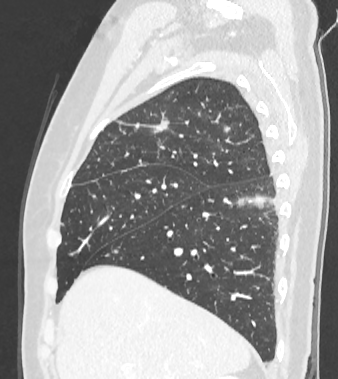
Chest CT, sagittal reformatted image, lung window (level -600, width 1500 HU).
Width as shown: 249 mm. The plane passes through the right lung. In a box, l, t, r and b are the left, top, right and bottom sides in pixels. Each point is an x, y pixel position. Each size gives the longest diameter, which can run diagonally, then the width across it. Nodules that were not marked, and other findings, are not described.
Findings: Two nodules are seen on this plane. (1) Solid lesion, 11 x 6 mm, in the right upper lobe, within l=158, t=119, r=168, b=130. (2) 4 mm lung nodule in the right upper lung, posteriorly, at (227, 129).
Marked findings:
Two pulmonary nodules, the largest 11 mm on this plane.